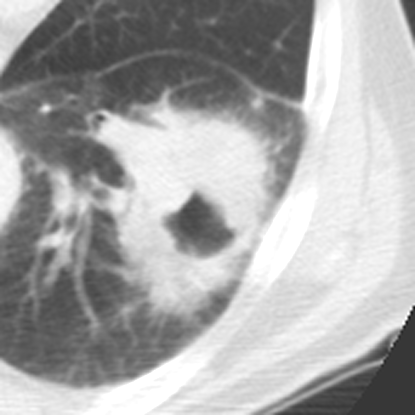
CT of the chest, six enlarged axial slices from top to bottom, lung window.
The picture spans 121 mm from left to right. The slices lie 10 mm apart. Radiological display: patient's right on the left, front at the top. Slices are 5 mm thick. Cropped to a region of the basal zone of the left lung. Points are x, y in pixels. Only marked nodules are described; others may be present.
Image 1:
There are two pulmonary lesions on this slice. (1) 66 x 48 mm cavitating mass in the basal zone of the left lung, at (204, 186). (2) 5 mm nodule in the left lung, peripheral, at (257, 104).
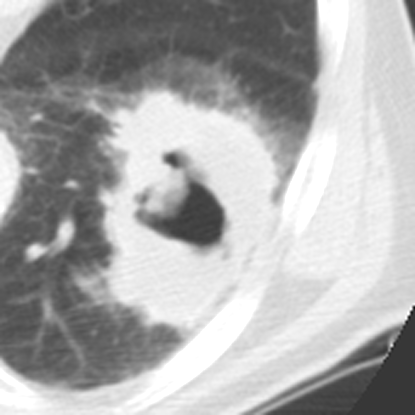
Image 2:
A cavitating mass is seen in the basal zone of the left lung, in contact with the chest wall pleura; it measures about 72 x 59 mm on this slice. There is cavitation within it.
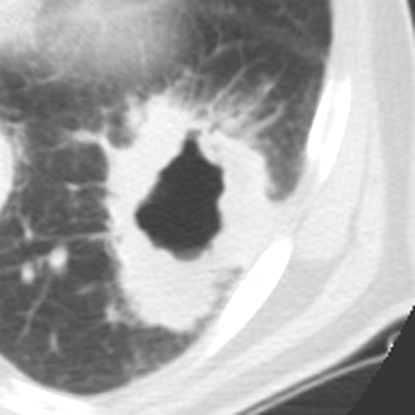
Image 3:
This slice shows a cavitating mass of about 76 x 56 mm in the left basal zone, abutting the pleura. There is cavitation within it.
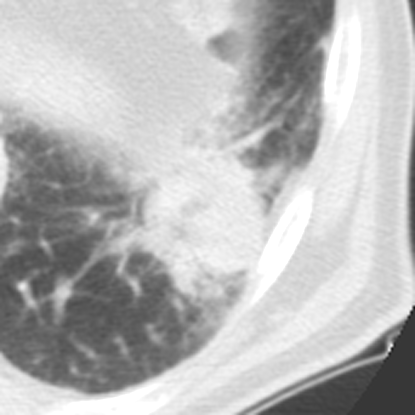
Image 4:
A mass is seen in the left basal lung; it measures about 58 x 40 mm on this slice.
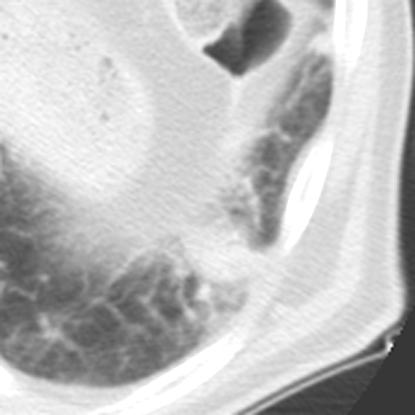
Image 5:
There is a mass in the left basal lung, measuring about 37 x 26 mm.
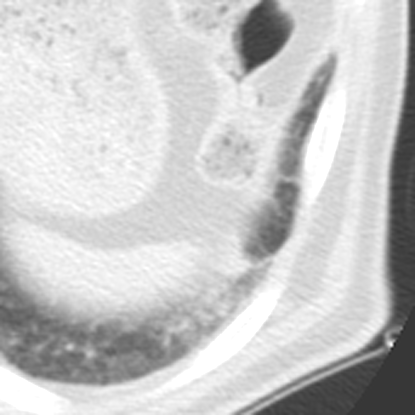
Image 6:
There is an elongated opacity in the basal zone of the left lung, measuring about 38 x 11 mm.
IMPRESSION: These slices show two lesions in the left lung.